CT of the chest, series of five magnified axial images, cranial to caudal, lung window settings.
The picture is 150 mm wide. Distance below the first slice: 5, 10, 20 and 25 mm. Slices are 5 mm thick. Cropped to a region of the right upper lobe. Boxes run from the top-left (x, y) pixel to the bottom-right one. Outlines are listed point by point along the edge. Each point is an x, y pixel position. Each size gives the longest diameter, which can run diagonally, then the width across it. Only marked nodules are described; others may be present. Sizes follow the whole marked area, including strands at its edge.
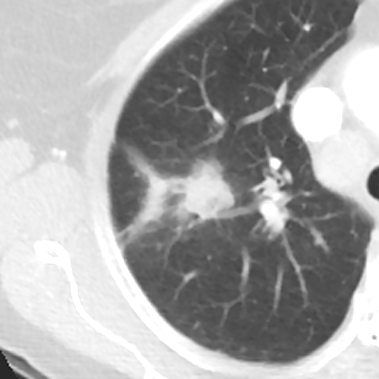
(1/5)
There is a solid mass in the right upper lobe, measuring about 19 x 18 mm. Location on the image: (184, 172) to (230, 217).
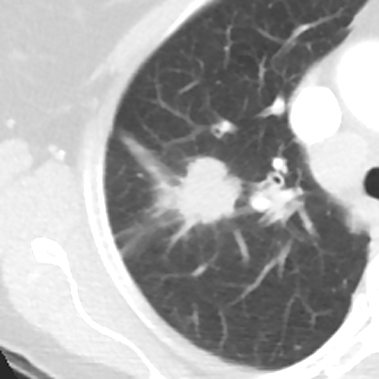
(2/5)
It measures about 29 x 24 mm on this slice. Its bounding box is (176, 159) to (237, 227).
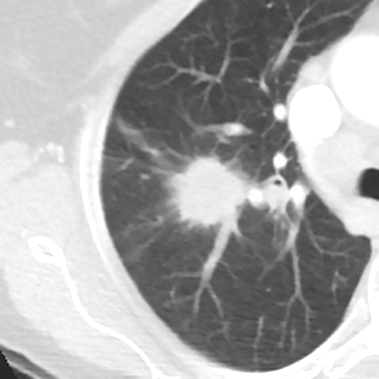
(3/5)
It measures about 31 x 27 mm on this slice. Its bounding box is (177, 159) to (244, 233).
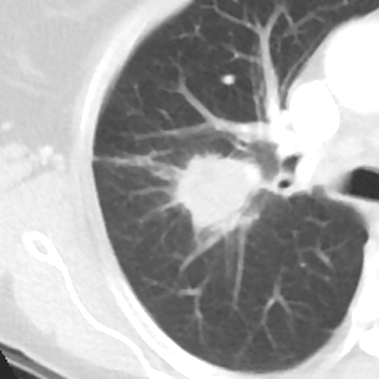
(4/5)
At this level it is about 35 x 30 mm. Its bounding box is (177, 157) to (262, 230).
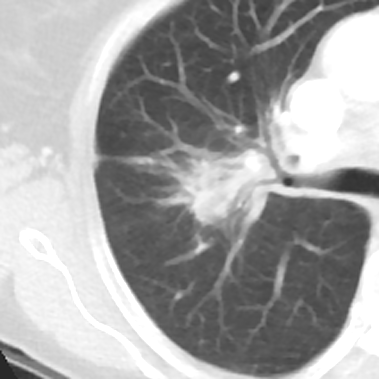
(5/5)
At this level it is about 35 x 20 mm. Its edge follows 267,163 261,160 263,170 256,173 202,170 188,183 192,191 195,185 203,190 198,219 223,213 240,188 271,178.
Impression: Solid mass in the right upper lobe, up to 35 mm on these images.